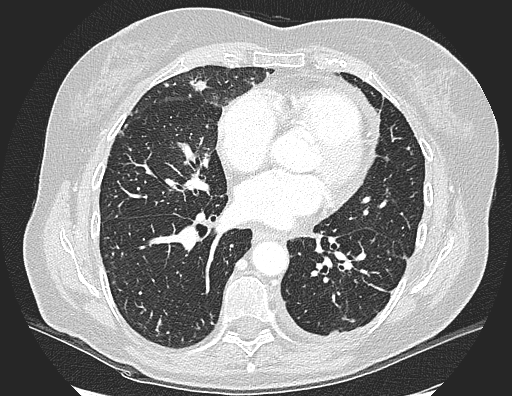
Thoracic CT, contrast-enhanced, whole-chest slice followed by magnified views.
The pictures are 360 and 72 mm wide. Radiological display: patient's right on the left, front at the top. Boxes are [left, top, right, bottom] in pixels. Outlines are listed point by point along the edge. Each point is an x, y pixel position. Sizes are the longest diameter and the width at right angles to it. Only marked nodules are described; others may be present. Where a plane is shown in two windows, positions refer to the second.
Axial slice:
Solid nodule in the right mid lung, anteriorly, close to the pleura, about 8 x 6 mm. Location on the image: [196, 80, 204, 90].
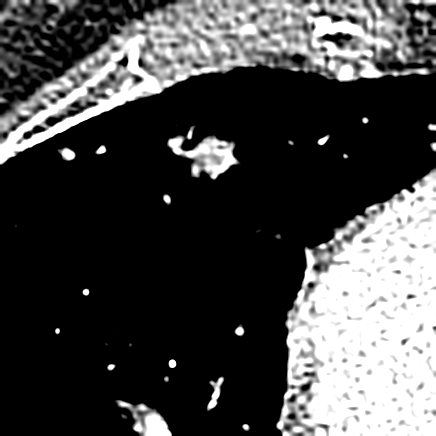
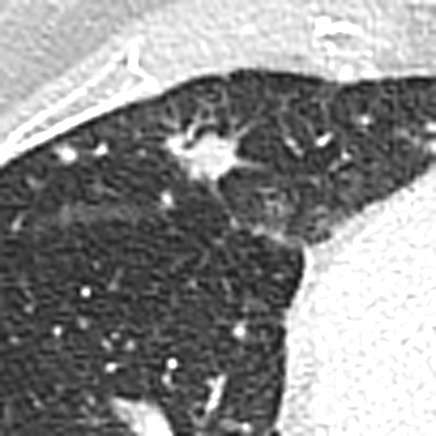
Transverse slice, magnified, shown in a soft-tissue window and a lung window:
Solid nodule in the lung, peripheral, about 8 x 6 mm. Distance to the pleura is about 8 mm. Its outline runs through 203,133 192,149 192,162 202,178 225,173 230,153 217,134.
IMPRESSION: Solid nodule in the mid zone of the right lung, up to 8 mm on these images.